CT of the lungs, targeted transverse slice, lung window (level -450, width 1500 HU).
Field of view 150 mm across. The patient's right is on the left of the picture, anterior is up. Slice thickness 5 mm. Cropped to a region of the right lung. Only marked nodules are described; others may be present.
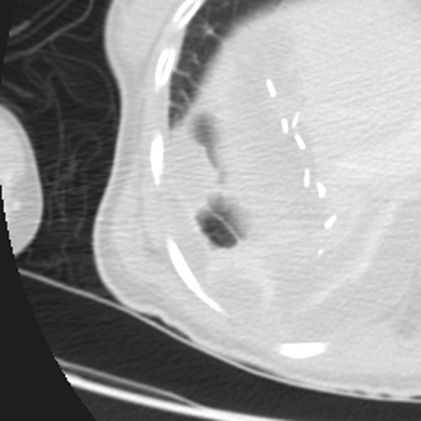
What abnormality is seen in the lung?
A solid lesion is seen in the right lung; it measures about 3.6 x 1.8 cm on this slice.